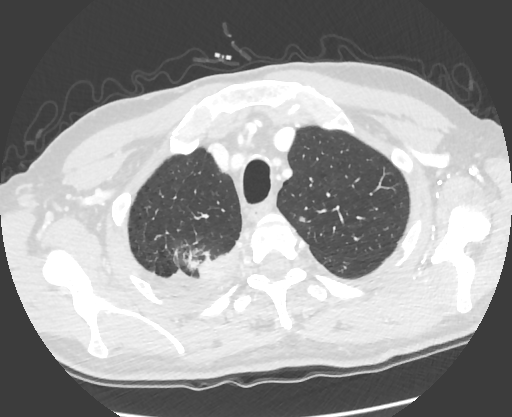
Chest CT, transverse slice, lung window settings.
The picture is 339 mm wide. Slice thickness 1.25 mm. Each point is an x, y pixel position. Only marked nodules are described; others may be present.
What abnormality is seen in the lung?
A nodule is seen in the apical zone of the left lung; it measures about 4 mm on this slice. It is larger on the slices above.
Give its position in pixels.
It lies at (302, 219).